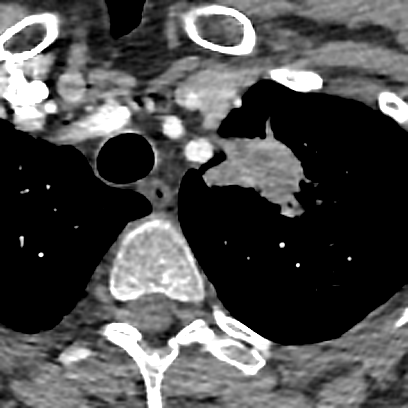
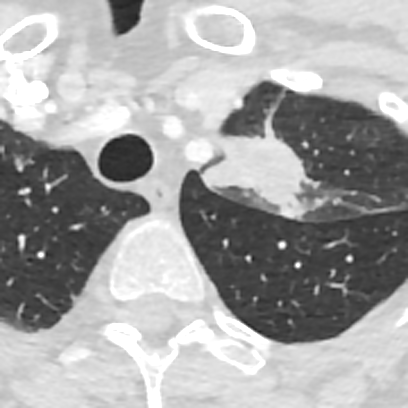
CT of the lungs, multiplanar views of a lung mass.
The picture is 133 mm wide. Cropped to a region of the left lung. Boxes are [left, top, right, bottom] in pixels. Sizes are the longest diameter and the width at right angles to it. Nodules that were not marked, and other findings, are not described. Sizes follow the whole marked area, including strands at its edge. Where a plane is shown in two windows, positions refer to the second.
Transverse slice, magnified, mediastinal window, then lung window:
Solid lung mass in the left lung, about 36 x 27 mm. It is dense throughout, with no ground-glass part. It is of soft-tissue attenuation, about 60 HU. Location on the image: [204, 130, 303, 217].
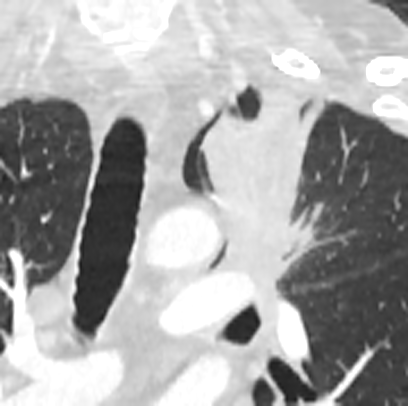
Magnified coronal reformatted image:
At this level it is about 64 x 35 mm. It lies within [206, 92, 309, 286].
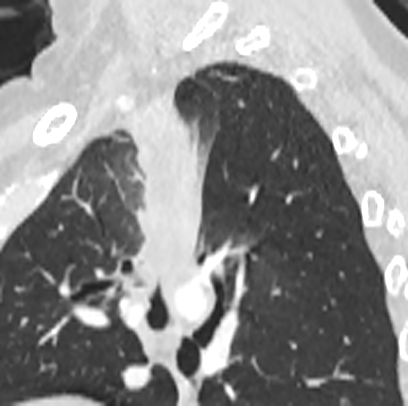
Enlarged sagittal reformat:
About 64 x 30 mm here. Position: [115, 92, 201, 286].
Conclusion: Solid lung mass in the left lung. It measures 36 x 27 mm on its widest slice and 64 mm from top to bottom, volume about 23 mL.